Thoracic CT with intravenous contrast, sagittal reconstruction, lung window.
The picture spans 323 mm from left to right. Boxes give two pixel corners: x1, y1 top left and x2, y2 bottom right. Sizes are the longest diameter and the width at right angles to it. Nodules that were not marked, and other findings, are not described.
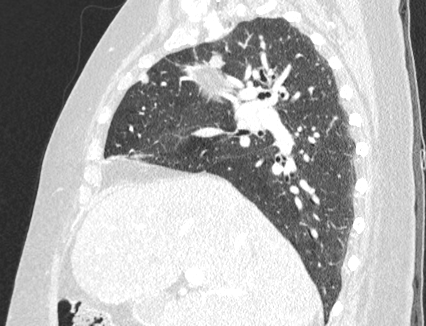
On this image: This plane shows two pulmonary nodules. (1) Solid nodule, 7 mm, anterior, within x1=142 y1=74 x2=148 y2=83. (2) 12 by 10 mm solid nodule, within x1=210 y1=54 x2=223 y2=65.
IMPRESSION: Multiple pulmonary nodules, up to 12 mm here.